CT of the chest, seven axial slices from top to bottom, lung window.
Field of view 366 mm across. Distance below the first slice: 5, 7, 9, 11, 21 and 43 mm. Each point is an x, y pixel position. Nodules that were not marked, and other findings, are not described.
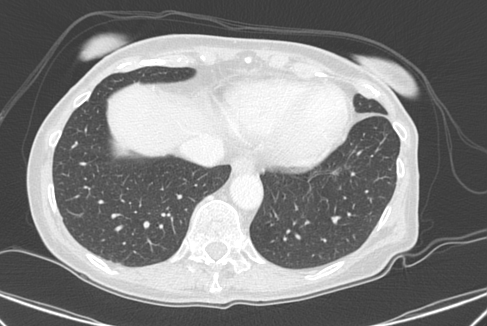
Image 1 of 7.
There is a solid nodule in the lower zone of the left lung, measuring about 0.9 x 0.6 cm. It lies at (336, 172).
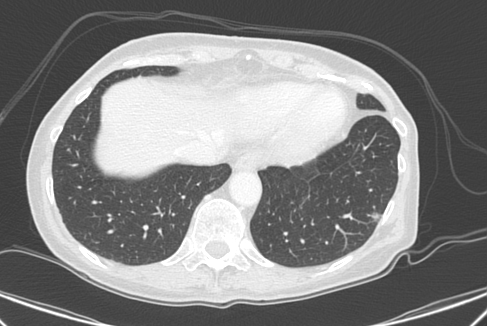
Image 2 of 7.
There is a solid nodule in the left basal lung, measuring about 0.7 x 0.6 cm. It lies at (376, 217).
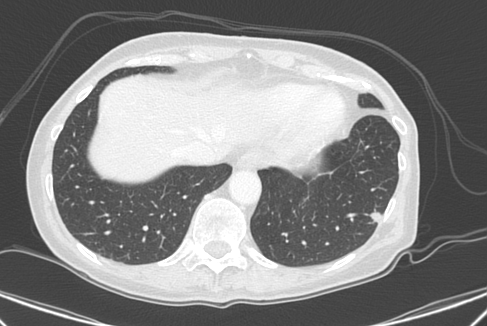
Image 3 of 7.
This slice shows a solid nodule of about 1.0 x 0.9 cm in the left basal zone, against the costal pleura. It lies at (376, 216).
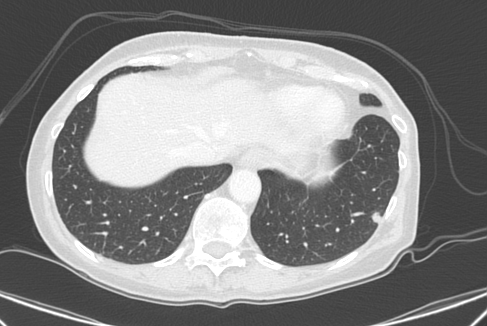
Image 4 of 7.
This slice shows a solid nodule of about 0.9 x 0.8 cm in the left basal zone, abutting the pleura. It is dense throughout, with no ground-glass part. It lies at (377, 217).
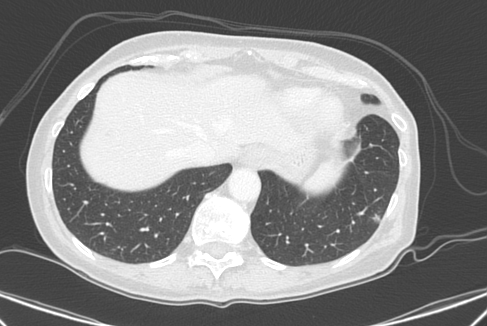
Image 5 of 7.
This slice shows a solid nodule of about 0.7 x 0.6 cm in the left basal zone. It lies at (377, 218).
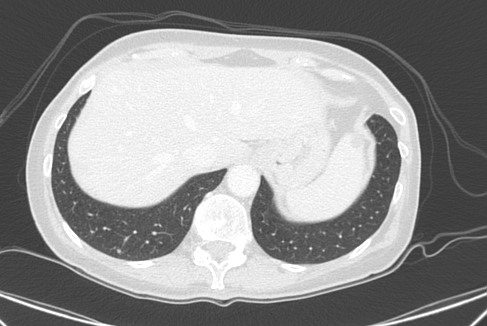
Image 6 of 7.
This slice shows a nodule of about 0.4 x 0.4 cm in the right basal lung, posteriorly, peripheral. Distance to the pleura is about 3 mm. It lies at (119, 250).
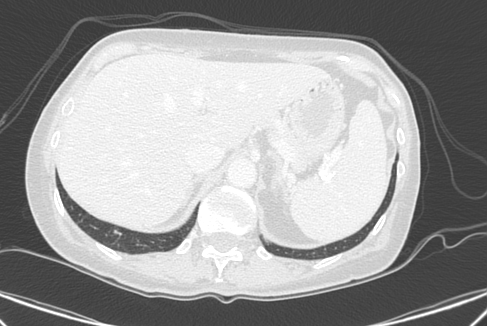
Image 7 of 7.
Nodule in the right basal zone, about 0.4 x 0.3 cm. This slice passes near its upper edge. It lies at (115, 232).
IMPRESSION: Multiple pulmonary nodules in both lungs.